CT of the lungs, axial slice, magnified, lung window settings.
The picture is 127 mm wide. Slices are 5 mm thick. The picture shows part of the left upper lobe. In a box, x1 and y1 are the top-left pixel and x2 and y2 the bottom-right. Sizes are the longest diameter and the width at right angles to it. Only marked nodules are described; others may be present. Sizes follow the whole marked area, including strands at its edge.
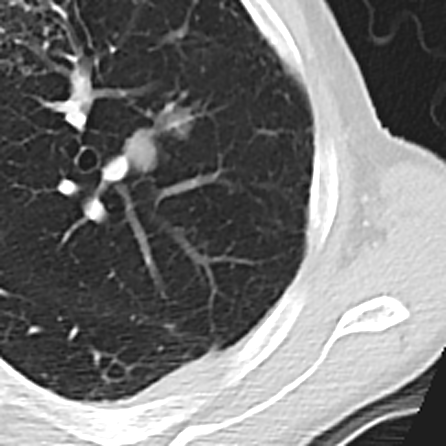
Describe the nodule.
Irregular nodule or cluster of touching nodules in the left upper lobe, surrounded by aerated lung, about 23 x 14 mm.
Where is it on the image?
It lies within x1=123 y1=99 x2=190 y2=170.